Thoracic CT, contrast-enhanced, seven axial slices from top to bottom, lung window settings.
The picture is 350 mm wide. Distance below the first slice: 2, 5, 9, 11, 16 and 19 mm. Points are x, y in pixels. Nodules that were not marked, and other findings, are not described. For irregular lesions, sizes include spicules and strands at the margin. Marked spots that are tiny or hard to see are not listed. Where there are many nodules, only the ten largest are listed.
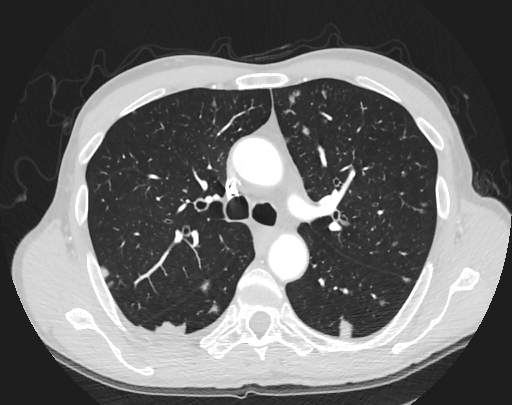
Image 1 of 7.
This slice shows many nodules. (1) 18 x 7 mm irregular nodule or cluster of touching nodules in the right lung, posterior, abutting the pleura, at (105, 272). (2) 22 x 11 mm irregular nodule or cluster of touching nodules in the right lung, posteriorly, abutting the pleura, at (167, 328). (3) Nodule, 11 x 6 mm, in the right lung, posterior, surrounded by aerated lung, at (204, 287). (4) Nodule, 9 mm, in the right lung, posteriorly, at (214, 310). (5) Cluster of touching nodules or irregular nodule, 12 x 7 mm, in the left lung, anterior, subpleural, at (296, 93). (6) Nodule, 8 x 5 mm, in the left lung, anterior, surrounded by aerated lung, at (306, 131). (7) 17 x 12 mm nodule in the left lung, posterior, against the costal pleura, at (346, 330). (8) 6 x 4 mm irregular nodule or cluster of touching nodules in the left lung, posterior, close to the pleura, at (382, 303). (9) Nodule, 7 x 5 mm, in the left lung, posterior, at (406, 280). (10) Nodule, 5 mm, in the left lung, peripheral, at (424, 205).
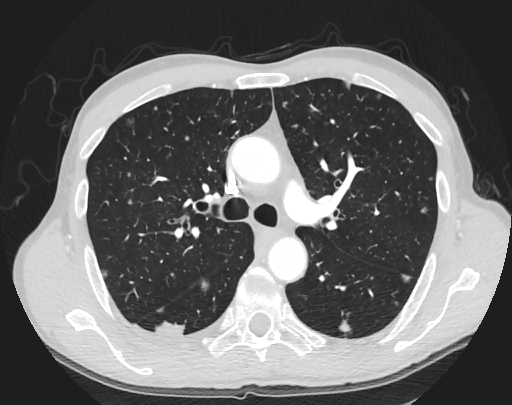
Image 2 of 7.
Numerous pulmonary nodules are seen on this slice. (1) 5 mm nodule in the right lung, posterior, at (104, 272). (2) 6 x 3 mm nodule in the right lung, posteriorly, at (160, 310). (3) Solid nodule, 21 x 11 mm, in the right lung, posteriorly, in contact with the chest wall pleura, at (166, 328). (4) 8 x 6 mm nodule in the right lung, posteriorly, away from the chest wall, at (205, 285). (5) Nodule, 5 x 3 mm, in the left lung, anterior, at (295, 125). (6) Nodule, 10 x 8 mm, in the left lung, posterior, at (344, 326). (7) 6 x 4 mm irregular nodule or cluster of touching nodules in the left mid lung, anteriorly, at (348, 85). (8) Nodule, 4 mm, in the left lung, posteriorly, peripheral, at (396, 303). (9) 9 x 6 mm nodule in the left lung, posterior, close to the pleura, at (406, 279). (10) Nodule, 6 x 4 mm, in the left lung, subpleural, at (424, 210).
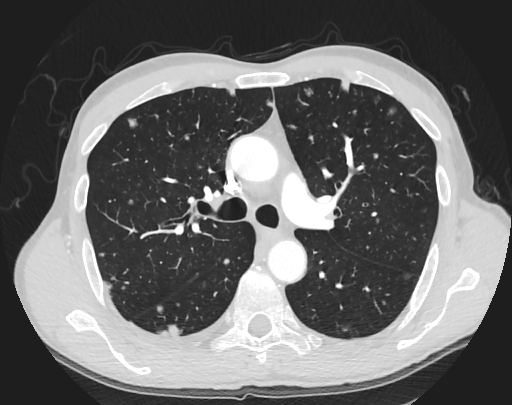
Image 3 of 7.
This slice shows many nodules. (1) Nodule, 10 x 4 mm, in the mid zone of the right lung, posteriorly, at (109, 287). (2) Nodule, 9 x 7 mm, in the right lung, anteriorly, subpleural, at (133, 123). (3) 5 mm nodule in the right lung, posteriorly, at (159, 309). (4) Solid nodule, 17 x 9 mm, in the right lung, posteriorly, at (172, 331). (5) 5 mm nodule in the right lung, away from the chest wall, at (227, 261). (6) Nodule, 6 mm, in the right mid zone, anteriorly, at (232, 93). (7) 7 mm nodule in the left lung, anterior, close to the pleura, at (309, 92). (8) 9 mm nodule in the left mid lung, anterior, against the costal pleura, at (345, 86). (9) 5 mm nodule in the left lung, away from the chest wall, at (376, 156). (10) Nodule, 6 mm, in the left mid zone, anteriorly, at (393, 109).
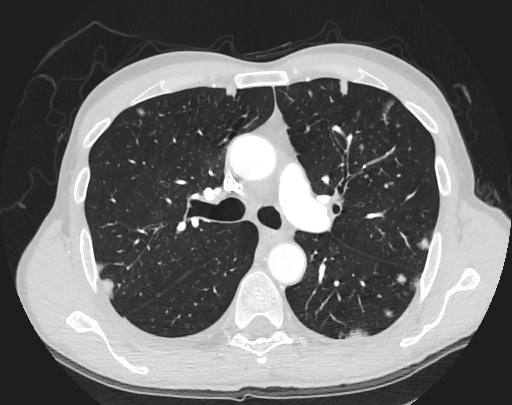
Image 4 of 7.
Numerous pulmonary nodules are seen on this slice. (1) 27 x 9 mm elongated, band-like lesion in the right mid zone, posteriorly, abutting the pleura, at (107, 284). (2) Nodule, 6 x 4 mm, in the right mid lung, anterior, close to the pleura, at (140, 111). (3) Nodule, 9 x 7 mm, in the mid zone of the right lung, anteriorly, in contact with the chest wall pleura, at (233, 93). (4) 10 x 6 mm nodule in the left mid lung, anterior, abutting the pleura, at (343, 84). (5) Nodule, 16 x 6 mm, in the mid zone of the left lung, posteriorly, at (356, 334). (6) Nodule, 6 x 3 mm, in the mid zone of the left lung, away from the chest wall, at (390, 183). (7) Nodule, 6 mm, in the mid zone of the left lung, posteriorly, peripheral, at (389, 314). (8) Nodule, 7 mm, in the left lung, posterior, peripheral, at (401, 278). (9) Nodule, 9 x 6 mm, in the left mid zone, posteriorly, at (415, 282). (10) Nodule, 9 x 7 mm, in the left mid lung, at (425, 243).
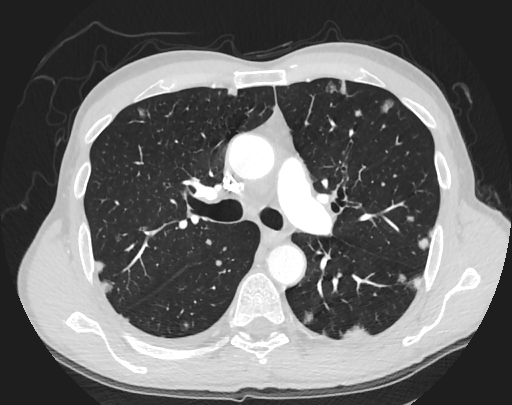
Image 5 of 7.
This slice shows many nodules. (1) Nodule, 10 x 6 mm, in the mid zone of the right lung, posterior, at (99, 264). (2) 11 x 7 mm nodule in the right mid zone, posterior, at (107, 286). (3) 8 x 6 mm nodule in the mid zone of the right lung, anteriorly, abutting the pleura, at (231, 92). (4) Nodule, 10 x 9 mm, in the mid zone of the left lung, posterior, at (308, 317). (5) 7 x 5 mm nodule in the left mid zone, anterior, peripheral, at (333, 88). (6) Nodule, 20 x 10 mm, in the left mid lung, posteriorly, against the costal pleura, at (357, 332). (7) 11 x 8 mm nodule in the left mid zone, anteriorly, close to the pleura, at (389, 104). (8) 6 mm nodule in the left lung, posteriorly, subpleural, at (402, 278). (9) Nodule, 10 x 7 mm, in the left mid zone, posteriorly, against the costal pleura, at (417, 282). (10) 9 x 7 mm nodule in the mid zone of the left lung, against the costal pleura, at (424, 243).
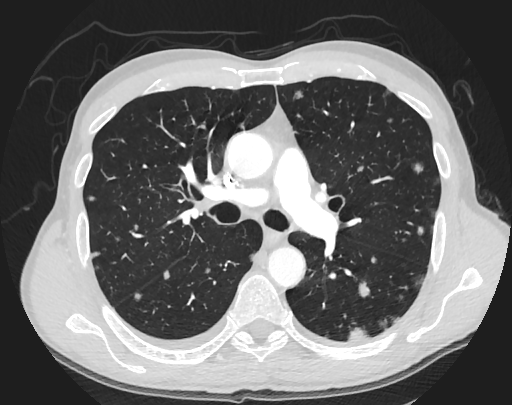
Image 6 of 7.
Numerous pulmonary nodules are seen on this slice. (1) 7 x 4 mm nodule in the right mid lung, posterior, at (96, 254). (2) 6 mm nodule in the right mid lung, anterior, surrounded by aerated lung, at (203, 126). (3) Nodule, 6 mm, in the mid zone of the left lung, anterior, subpleural, at (298, 95). (4) Nodule, 17 x 10 mm, in the left mid lung, posteriorly, against the costal pleura, at (358, 333). (5) Nodule, 14 x 9 mm, in the mid zone of the left lung, posteriorly, surrounded by aerated lung, at (364, 291). (6) 9 x 6 mm nodule in the mid zone of the left lung, posterior, abutting the pleura, at (383, 323). (7) 6 mm nodule in the left mid lung, posteriorly, at (394, 320). (8) Nodule, 9 mm, in the left mid zone, peripheral, at (418, 167). (9) Nodule, 11 x 7 mm, in the mid zone of the left lung, posteriorly, in contact with the chest wall pleura, at (419, 280). (10) Nodule, 8 x 6 mm, in the left mid zone, at (421, 230).
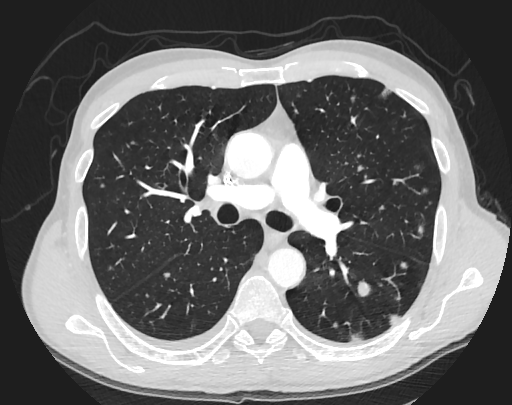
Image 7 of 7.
This slice shows many nodules. (1) 5 mm nodule in the right mid lung, posteriorly, at (167, 275). (2) 4 mm nodule in the left mid zone, posterior, subpleural, at (336, 325). (3) Nodule, 4 mm, in the mid zone of the left lung, anteriorly, at (353, 98). (4) Nodule, 10 x 6 mm, in the left mid zone, posteriorly, at (355, 337). (5) 4 mm nodule in the mid zone of the left lung, away from the chest wall, at (359, 169). (6) Nodule, 12 x 10 mm, in the mid zone of the left lung, posterior, surrounded by aerated lung, at (364, 289). (7) Nodule, 7 x 5 mm, in the left mid zone, anterior, at (386, 92). (8) Nodule, 11 x 7 mm, in the left mid zone, posteriorly, in contact with the chest wall pleura, at (393, 318). (9) Nodule, 6 mm, in the mid zone of the left lung, at (421, 230). (10) 4 mm nodule in the left mid lung, peripheral, at (425, 190).
Impression: These slices show multiple nodules in both lungs.